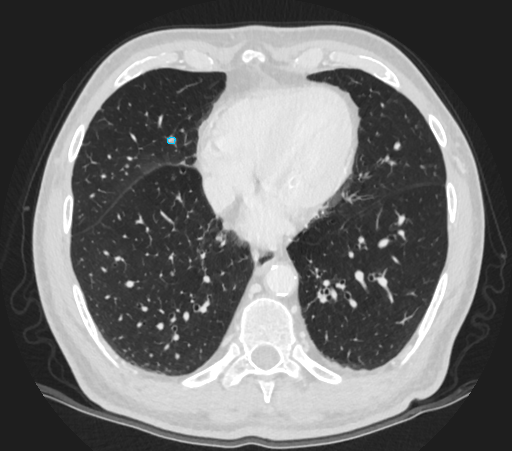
CT of the lungs with intravenous contrast, axial slice through the lower lungs, lung window (level -450, width 1500 HU).
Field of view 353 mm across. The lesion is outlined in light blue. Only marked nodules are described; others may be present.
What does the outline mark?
Nodule in the right lower lung, anterior, away from the chest wall, about 5 mm.